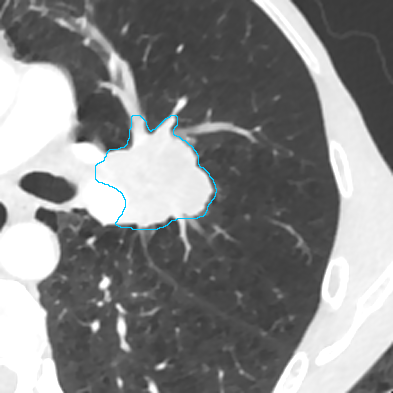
CT of the chest, transverse slice, magnified, lung window (level -600, width 1500 HU).
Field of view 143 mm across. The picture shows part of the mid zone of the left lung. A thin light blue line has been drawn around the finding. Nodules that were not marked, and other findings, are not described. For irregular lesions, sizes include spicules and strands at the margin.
FINDINGS: This slice shows an irregularly shaped solid mass of about 44 by 42 mm in the left mid zone.
Conclusion: Solid mass in the left mid zone, 44 mm.